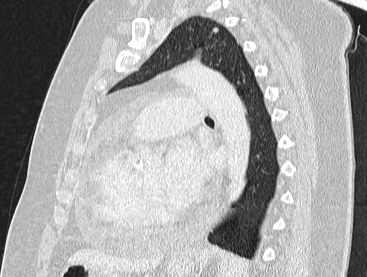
CT of the chest with intravenous contrast, sagittal reformat, lung window settings.
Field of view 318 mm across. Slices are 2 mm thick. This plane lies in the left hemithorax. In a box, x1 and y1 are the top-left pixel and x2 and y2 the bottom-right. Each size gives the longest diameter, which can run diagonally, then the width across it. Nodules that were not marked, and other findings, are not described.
FINDINGS: There is a nodule in the left upper lobe, measuring about 0.6 x 0.5 cm. Its bounding box is x1=212 y1=27 x2=218 y2=32.
Summary: Nodule in the left upper lobe, 0.6 cm in average diameter.